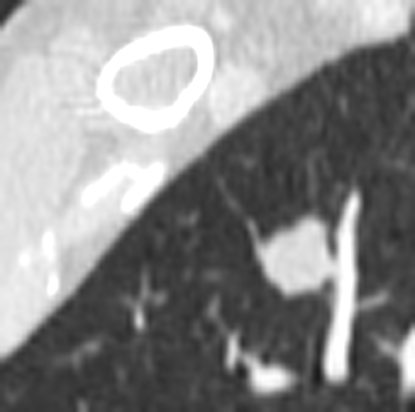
CT of the lungs, targeted sagittal reformatted image, lung window (level -500, width 1500 HU).
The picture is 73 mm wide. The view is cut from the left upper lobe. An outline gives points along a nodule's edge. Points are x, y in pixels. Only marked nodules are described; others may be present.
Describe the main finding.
Solid pulmonary nodule in the left upper lobe, about 16 x 14 mm.
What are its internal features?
It is of uniform soft-tissue density and hides the vessels within it.
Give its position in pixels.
Its outline runs through 318,212 309,213 297,229 277,229 258,247 265,277 281,296 320,296 334,272 328,224.